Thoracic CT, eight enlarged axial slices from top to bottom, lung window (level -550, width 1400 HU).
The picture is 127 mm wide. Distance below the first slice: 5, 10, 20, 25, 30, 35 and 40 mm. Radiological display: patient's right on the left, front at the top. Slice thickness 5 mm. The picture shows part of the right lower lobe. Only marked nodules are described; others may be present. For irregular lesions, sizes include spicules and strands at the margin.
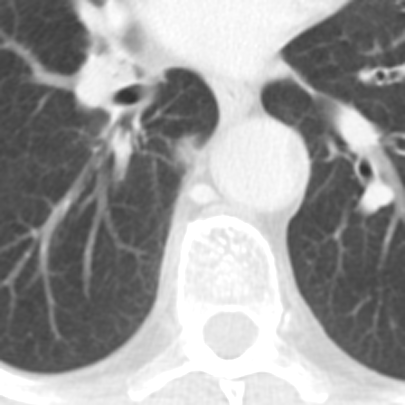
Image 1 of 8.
This slice shows a solid lesion of about 11 by 7 mm in the right lower lobe.
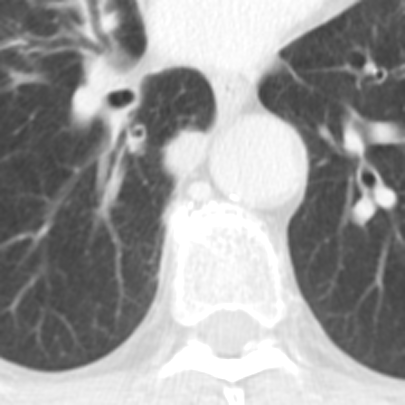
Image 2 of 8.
This slice shows a solid lesion of about 19 by 12 mm in the right lower lobe.
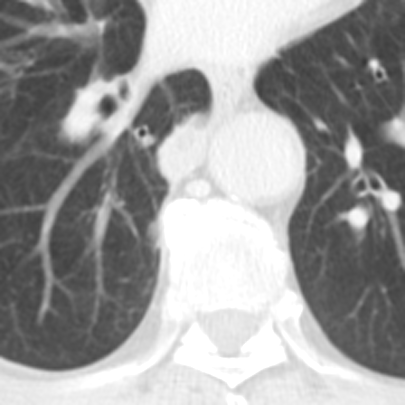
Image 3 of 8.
There is a solid lesion in the right lower lobe, measuring about 25 by 13 mm.
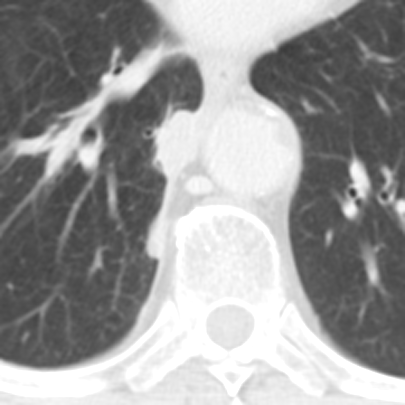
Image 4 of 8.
There is an elongated, band-like lesion in the right lower lobe, measuring about 48 by 14 mm. It is dense throughout, with no ground-glass part.
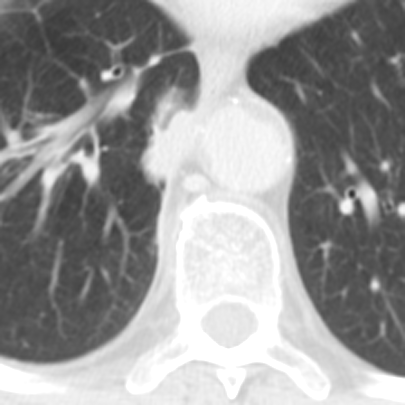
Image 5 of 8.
A solid lesion is seen in the right lower lobe; it measures about 26 by 11 mm on this slice.
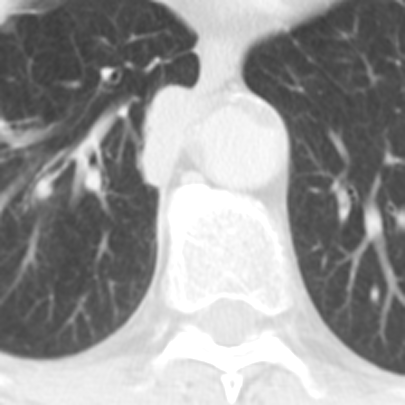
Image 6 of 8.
This slice shows an elongated solid lesion of about 36 by 14 mm in the right lower lobe.
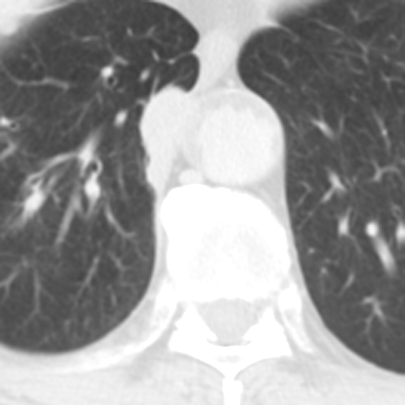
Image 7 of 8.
Elongated solid lesion in the right lower lobe, about 35 by 14 mm.
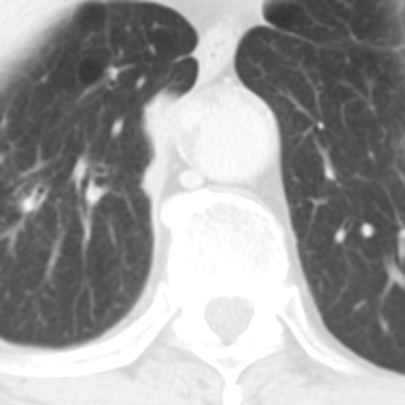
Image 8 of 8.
There is a band-like opacity in the right lower lobe, measuring about 36 by 10 mm.
Impression: Solid lesion in the right lower lobe, up to 48 mm on these images.